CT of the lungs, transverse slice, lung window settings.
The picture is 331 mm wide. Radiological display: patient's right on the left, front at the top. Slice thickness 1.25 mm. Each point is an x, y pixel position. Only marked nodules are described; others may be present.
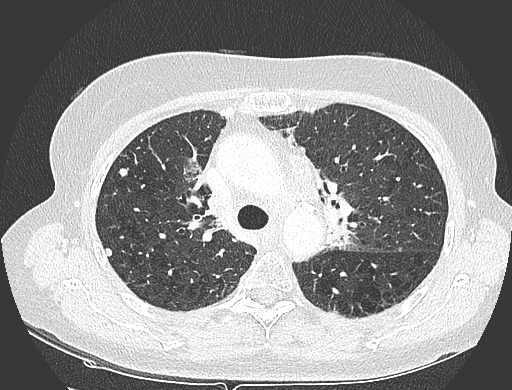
- Findings: There are two pulmonary nodules on this slice. (1) Nodule, 6 by 4 mm, in the upper zone of the right lung, at (109, 252). (2) Nodule, 6 by 4 mm, in the right upper zone, anterior, at (123, 172).
- Impression: Multiple pulmonary nodules in the right lung, up to 6 mm here.